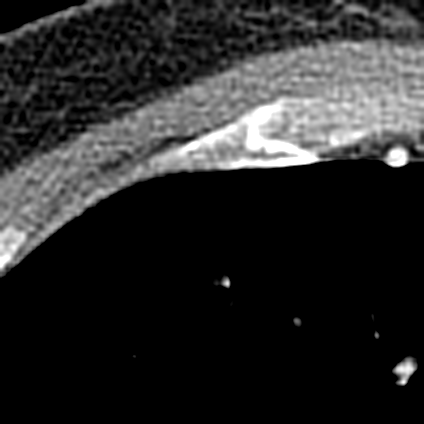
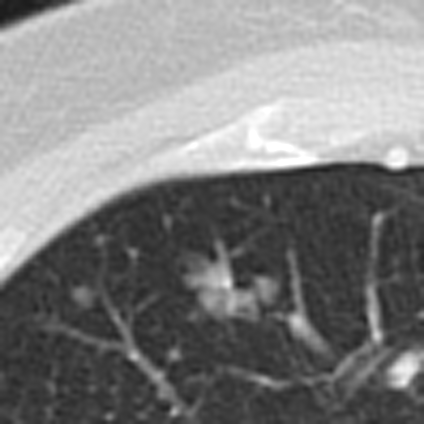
CT of the lungs, magnified transverse slice, mediastinal window, then lung window.
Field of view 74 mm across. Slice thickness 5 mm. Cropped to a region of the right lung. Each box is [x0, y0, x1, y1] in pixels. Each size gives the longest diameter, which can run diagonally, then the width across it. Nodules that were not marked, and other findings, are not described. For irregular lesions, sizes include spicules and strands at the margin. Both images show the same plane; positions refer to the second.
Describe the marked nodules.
At least two nodules are seen on this slice. (1) Nodule, 4 mm, in the right lung, close to the pleura, within [77, 287, 93, 307]. (2) 16 x 9 mm irregular nodule or cluster of touching nodules in the right lung, within [184, 261, 277, 316].